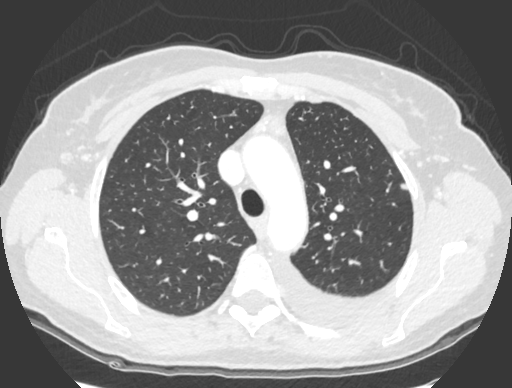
CT of the chest, five axial slices from top to bottom, lung window settings.
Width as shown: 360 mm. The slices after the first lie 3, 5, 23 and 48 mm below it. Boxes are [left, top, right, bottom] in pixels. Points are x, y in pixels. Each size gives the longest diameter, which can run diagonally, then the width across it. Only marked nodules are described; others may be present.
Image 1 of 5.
Nodule in the left lung, in contact with the chest wall pleura, about 0.6 x 0.4 cm. Location on the image: [401, 184, 407, 190].
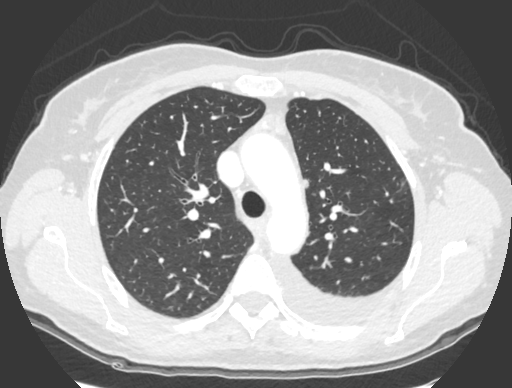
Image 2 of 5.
This slice shows a nodule of about 0.7 x 0.4 cm in the left lung. It lies at (306, 183).
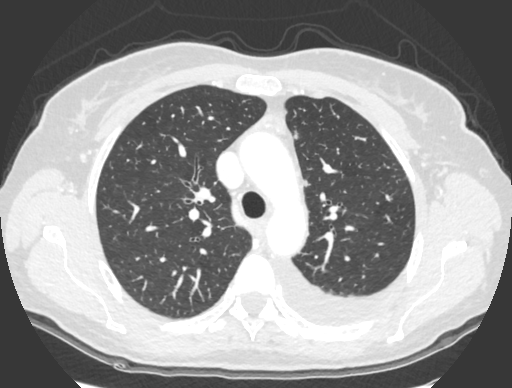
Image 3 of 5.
Two nodules are seen on this slice. (1) 0.4 x 0.2 cm nodule in the left lung, anteriorly, at (296, 135). (2) Nodule, 0.5 x 0.3 cm, in the left lung, at (306, 182).
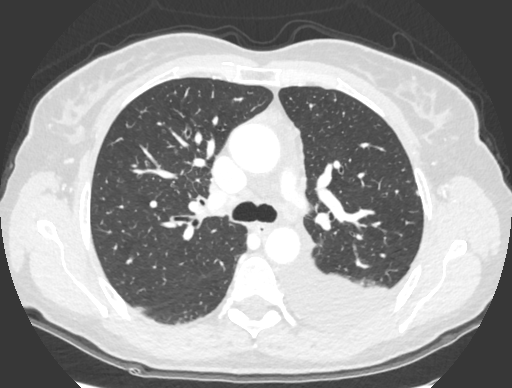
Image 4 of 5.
Nodule in the left lung, abutting the pleura, about 0.5 x 0.3 cm. It lies at (418, 193).
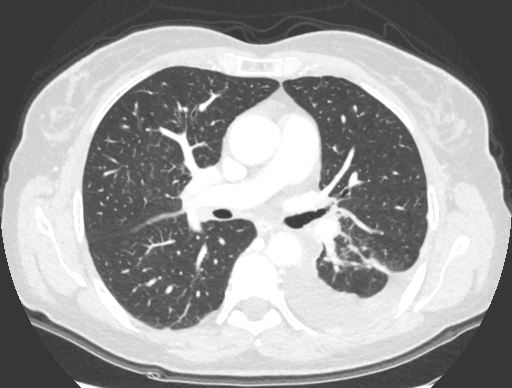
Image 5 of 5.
There is a nodule in the left lung, posteriorly, measuring about 0.4 x 0.3 cm. Position: (364, 248).
IMPRESSION: These slices show multiple nodules in the left lung.